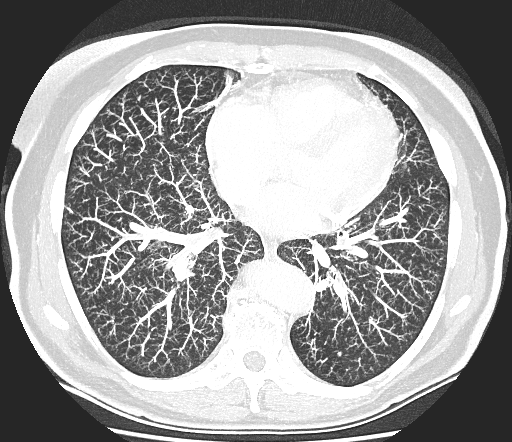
CT of the lungs, 11 mm axial MIP, lung window.
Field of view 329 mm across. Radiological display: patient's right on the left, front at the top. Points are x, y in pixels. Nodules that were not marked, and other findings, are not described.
{"findings": "A nodule is seen in the lower zone of the left lung, posteriorly; it measures about 4 mm on this projection.", "position": "(339, 354).", "impression": "Left lower zone: nodule, 4 mm."}